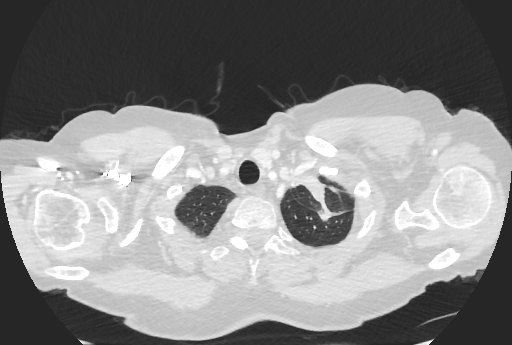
CT of the lungs with intravenous contrast, axial slice, lung window settings.
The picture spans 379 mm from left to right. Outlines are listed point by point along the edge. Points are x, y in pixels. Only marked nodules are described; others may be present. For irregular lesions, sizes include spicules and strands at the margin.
- Findings: This slice shows a solid mass of about 3.7 x 1.6 cm in the left lung.
- Position: Its edge follows (300, 178) (297, 185) (302, 184) (310, 191) (325, 210) (324, 215) (319, 215) (324, 219) (329, 218) (331, 214) (324, 202) (322, 184) (316, 179) (315, 175) (305, 175).